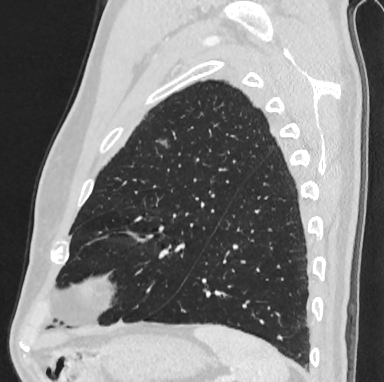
Thoracic CT, sagittal reformat, lung window (level -450, width 1500 HU).
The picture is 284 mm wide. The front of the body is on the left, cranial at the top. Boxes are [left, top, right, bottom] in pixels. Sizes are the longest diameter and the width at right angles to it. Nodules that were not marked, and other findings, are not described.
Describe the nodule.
There is a nodule in the upper lung, measuring about 6 x 4 mm.
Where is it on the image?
Location on the image: [160, 139, 167, 144].